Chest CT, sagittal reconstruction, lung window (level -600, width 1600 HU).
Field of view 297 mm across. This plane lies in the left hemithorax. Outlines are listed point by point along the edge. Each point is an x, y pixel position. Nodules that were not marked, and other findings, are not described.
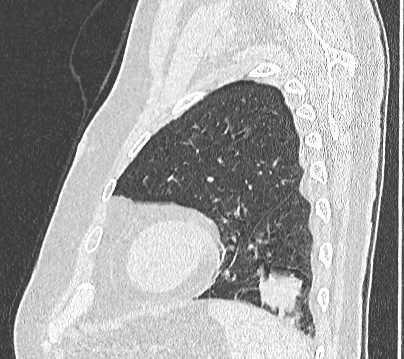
- Findings: This plane shows a solid mass of about 44 x 34 mm in the left lower lobe.
- Appearance: It is of uniform soft-tissue density and hides the vessels within it.
- Position: Its outline runs through 269,271 268,278 259,284 259,298 264,304 277,309 278,317 296,324 300,315 295,311 299,309 297,295 303,288 302,280 295,276 279,276.
- Impression: Solid mass in the left lower lobe, 44 mm. A lung mass over 3 cm is treated as cancer until proven otherwise and usually needs PET/CT and tissue sampling.